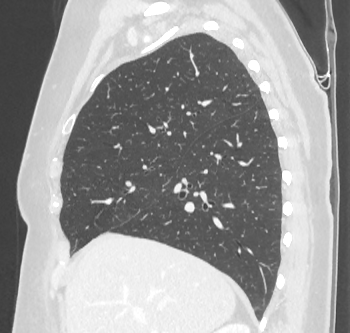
CT of the lungs with intravenous contrast, sagittal reformatted image, lung window.
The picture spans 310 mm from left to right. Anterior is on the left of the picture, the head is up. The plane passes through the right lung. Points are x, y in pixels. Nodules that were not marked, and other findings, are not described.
Description: A pulmonary nodule is seen in the right apical lung; it measures about 5 mm on this plane. Location on the image: (191, 53).
Impression: 5 mm pulmonary nodule in the right apical lung.